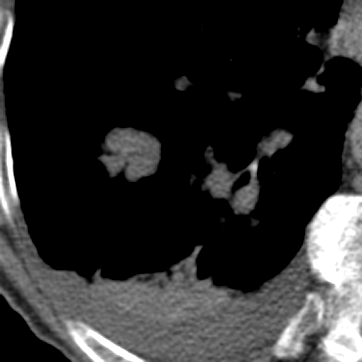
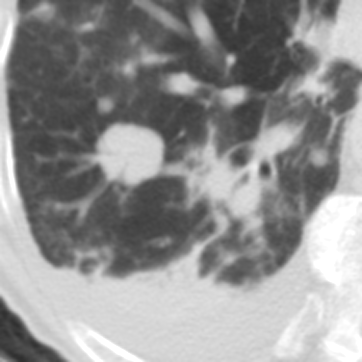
Thoracic CT, magnified transverse slice, shown in a soft-tissue window and a lung window.
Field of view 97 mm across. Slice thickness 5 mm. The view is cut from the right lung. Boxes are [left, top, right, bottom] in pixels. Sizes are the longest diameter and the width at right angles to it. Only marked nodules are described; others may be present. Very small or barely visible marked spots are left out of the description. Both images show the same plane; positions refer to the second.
FINDINGS: At least four nodules are seen on this slice. (1) 8 by 6 mm nodule in the right lung, subpleural, within [31, 2, 57, 22]. (2) 6 by 4 mm nodule in the right lung, away from the chest wall, within [96, 96, 113, 116]. (3) 20 by 17 mm solid nodule in the right lung, surrounded by aerated lung, within [96, 126, 163, 188]. (4) Nodule, 7 mm, close to the pleura, within [305, 146, 328, 168].
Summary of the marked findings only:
Multiple pulmonary nodules, up to 20 mm here.